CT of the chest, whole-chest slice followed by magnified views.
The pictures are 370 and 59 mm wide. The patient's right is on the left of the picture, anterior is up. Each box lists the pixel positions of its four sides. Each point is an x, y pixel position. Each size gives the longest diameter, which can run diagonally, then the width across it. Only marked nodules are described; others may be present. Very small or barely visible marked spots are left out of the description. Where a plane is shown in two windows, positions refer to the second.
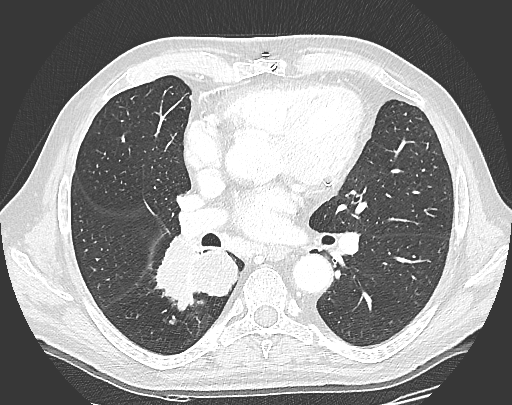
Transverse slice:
This slice shows two pulmonary lesions. (1) 5 mm nodule in the right lung, posteriorly, away from the chest wall, at (171, 322). (2) Solid mass, 62 by 54 mm, in the right mid zone, abutting the mediastinal or hilar structures, within left=156, top=236, right=238, bottom=310.
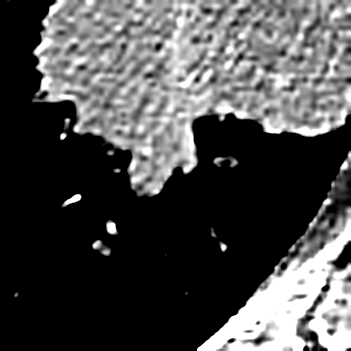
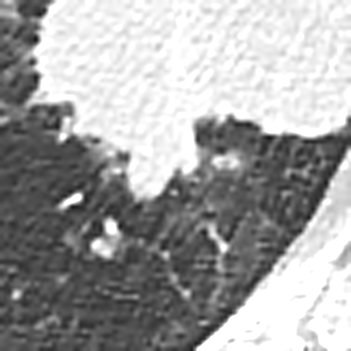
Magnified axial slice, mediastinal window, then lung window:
A nodule is seen in the lung, away from the chest wall; it measures about 5 mm on this slice. It lies within left=91, top=238, right=116, bottom=263.
IMPRESSION: Two lesions are seen on these slices in the right lung.